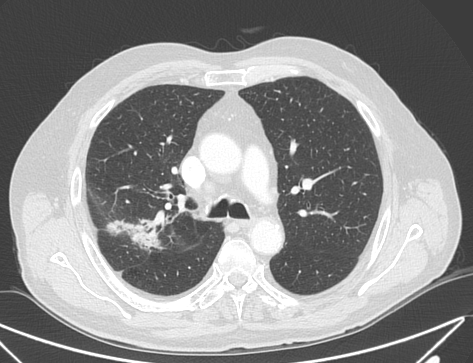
CT of the chest, axial image, lung window settings.
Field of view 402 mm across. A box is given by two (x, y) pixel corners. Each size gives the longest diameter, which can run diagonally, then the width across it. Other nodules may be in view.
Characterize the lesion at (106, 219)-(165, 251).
Irregularly shaped mass in the right lung, posterior, about 54 by 25 mm.